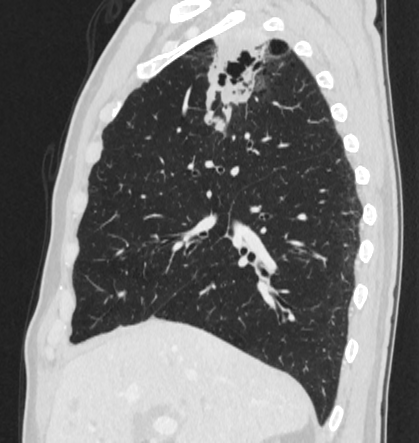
Thoracic CT, sagittal reconstruction, lung window.
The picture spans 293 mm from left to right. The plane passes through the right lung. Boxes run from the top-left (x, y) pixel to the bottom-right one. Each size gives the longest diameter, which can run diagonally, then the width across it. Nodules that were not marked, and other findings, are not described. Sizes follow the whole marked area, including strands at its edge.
On this image: There are two pulmonary lesions on this plane. (1) Solid lung nodule, 9 by 7 mm, in the right upper lobe, within (217, 120) to (225, 129). (2) Mass, 60 by 47 mm, in the right upper lobe, within (207, 32) to (268, 101).
Conclusion: Two pulmonary lesions, the largest 60 mm on this plane.